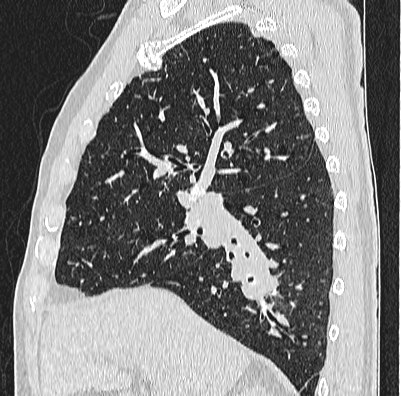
Thoracic CT, sagittal reformatted image, lung window.
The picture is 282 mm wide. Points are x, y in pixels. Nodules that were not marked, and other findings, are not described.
This plane shows two pulmonary lesions. (1) Solid mass, 30 by 22 mm, in the mid zone, at (216, 230). (2) 24 by 11 mm solid mass in the lower lobe, posterior, at (254, 292).